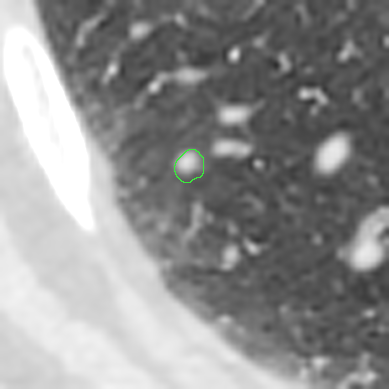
CT of the lungs, magnified transverse slice, lung window settings.
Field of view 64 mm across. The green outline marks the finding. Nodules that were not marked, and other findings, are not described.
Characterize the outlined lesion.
Nodule in the lung, peripheral, about 0.5 x 0.4 cm.